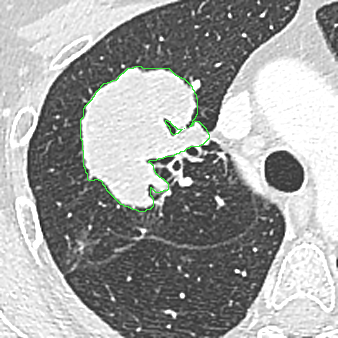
CT of the chest, axial slice, magnified, lung window (level -600, width 1600 HU).
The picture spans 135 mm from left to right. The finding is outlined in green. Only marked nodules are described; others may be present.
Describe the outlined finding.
There is a solid mass in the lung, measuring about 5.7 x 5.1 cm.